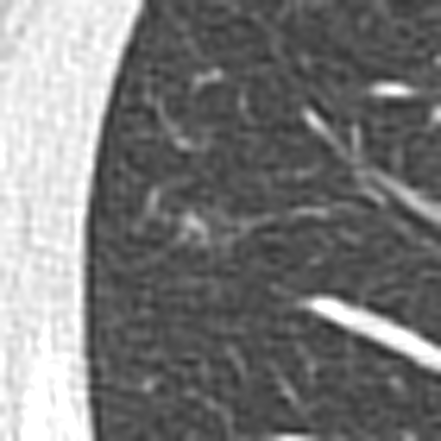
CT of the lungs, magnified axial slice, lung window.
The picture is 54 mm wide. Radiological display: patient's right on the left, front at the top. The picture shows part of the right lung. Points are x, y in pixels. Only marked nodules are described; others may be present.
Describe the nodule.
Pulmonary nodule in the right lung, about 0.4 x 0.4 cm.
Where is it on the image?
Location on the image: (196, 222).